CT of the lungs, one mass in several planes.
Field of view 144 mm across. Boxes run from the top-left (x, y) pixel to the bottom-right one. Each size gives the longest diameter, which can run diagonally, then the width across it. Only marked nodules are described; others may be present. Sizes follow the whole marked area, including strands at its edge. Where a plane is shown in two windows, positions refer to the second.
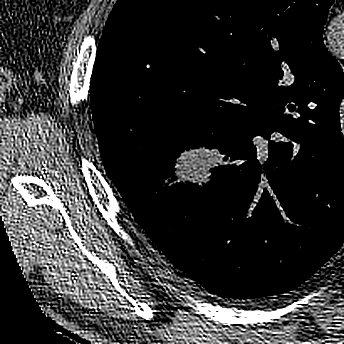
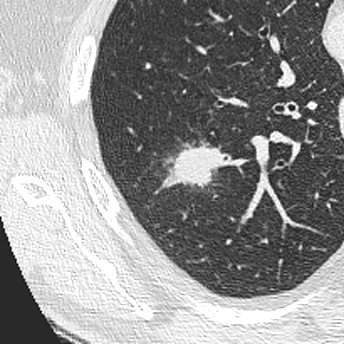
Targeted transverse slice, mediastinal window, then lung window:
This slice shows an irregular solid mass of about 31 by 21 mm in the lung. It is dense throughout, with no ground-glass part. Location on the image: (159, 139) to (225, 190).
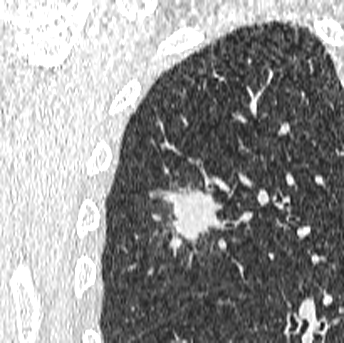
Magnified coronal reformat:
A solid mass is seen in the lung; it measures about 25 by 23 mm on this plane. Position: (171, 191) to (221, 241).
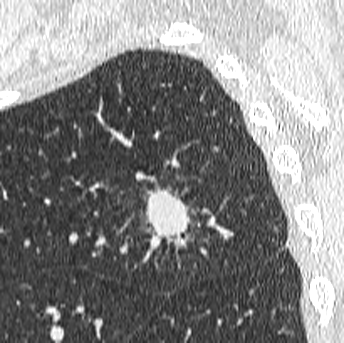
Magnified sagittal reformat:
There is a solid mass in the lung, measuring about 27 by 20 mm. It lies within (147, 191) to (188, 244).
Impression: Solid mass in the lung. It measures 31 by 21 mm on its widest slice and 22 mm from top to bottom, volume about 5.1 mL.